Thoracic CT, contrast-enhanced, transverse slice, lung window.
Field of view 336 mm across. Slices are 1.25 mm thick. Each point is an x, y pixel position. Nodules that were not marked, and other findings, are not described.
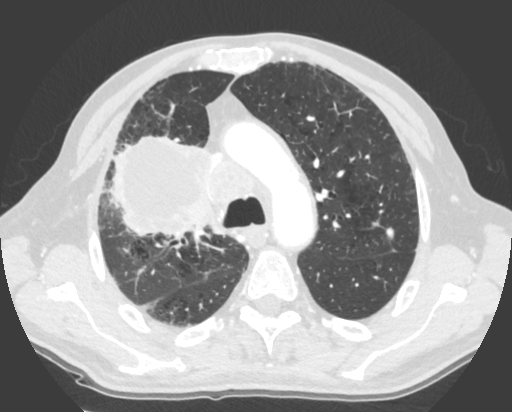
- Findings: There is a solid nodule in the left upper lung, measuring about 0.6 x 0.4 cm. This slice passes near its lower edge.
- Position: It lies at (390, 231).